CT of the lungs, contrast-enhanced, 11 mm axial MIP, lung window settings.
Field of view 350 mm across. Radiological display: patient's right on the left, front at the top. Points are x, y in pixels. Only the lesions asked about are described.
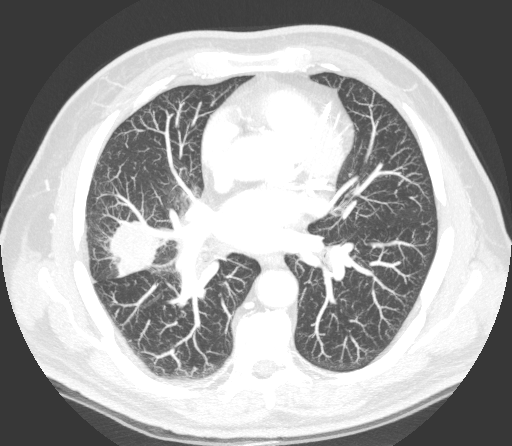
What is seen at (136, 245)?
Solid mass in the mid zone of the right lung, about 4.1 x 3.4 cm.